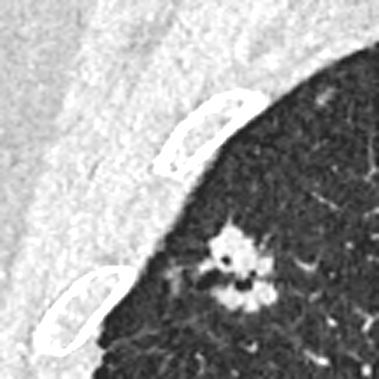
Thoracic CT, enlarged sagittal reformat, lung window settings.
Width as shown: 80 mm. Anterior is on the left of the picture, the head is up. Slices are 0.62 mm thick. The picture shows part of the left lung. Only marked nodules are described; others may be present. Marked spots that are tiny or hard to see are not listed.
Solid pulmonary nodule in the left lung, about 1.5 x 1.0 cm.